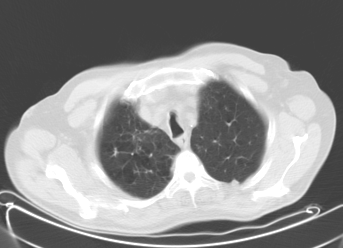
CT of the lungs, series of four axial images, cranial to caudal, lung window settings.
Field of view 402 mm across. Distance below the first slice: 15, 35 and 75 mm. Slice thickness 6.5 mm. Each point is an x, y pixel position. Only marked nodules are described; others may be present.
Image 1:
Nodule in the left upper zone, posteriorly, in contact with the chest wall pleura, about 10 x 7 mm. Location on the image: (234, 182).
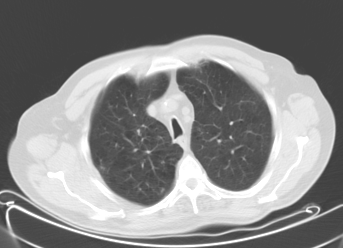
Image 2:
No marked nodule on this slice.
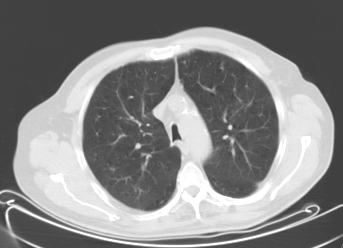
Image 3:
No nodule is recorded at this level.
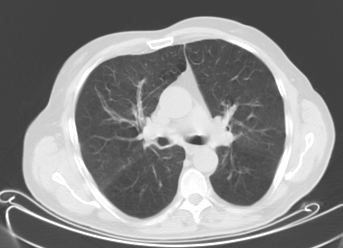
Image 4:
There is a nodule in the right lung, anteriorly, measuring about 4 mm. It lies at (146, 64).
Conclusion: These slices show two nodules, one in each lung.